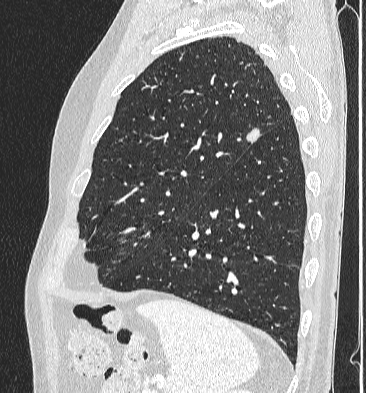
Chest CT, sagittal reconstruction, lung window settings.
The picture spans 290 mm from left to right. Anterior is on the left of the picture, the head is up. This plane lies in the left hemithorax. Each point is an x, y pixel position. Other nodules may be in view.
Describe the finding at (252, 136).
Ovoid solid pulmonary nodule in the left lung, posterior, about 1.2 x 0.9 cm.